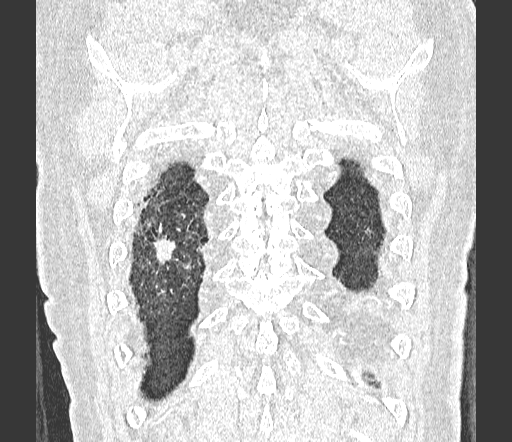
CT of the lungs with intravenous contrast, coronal reformat, lung window (level -600, width 1500 HU).
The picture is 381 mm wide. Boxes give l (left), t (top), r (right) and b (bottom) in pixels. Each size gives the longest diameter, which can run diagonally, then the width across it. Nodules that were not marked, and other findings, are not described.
Solid pulmonary nodule in the right mid zone, about 18 x 17 mm. Its bounding box is l=155, t=239, r=175, b=259.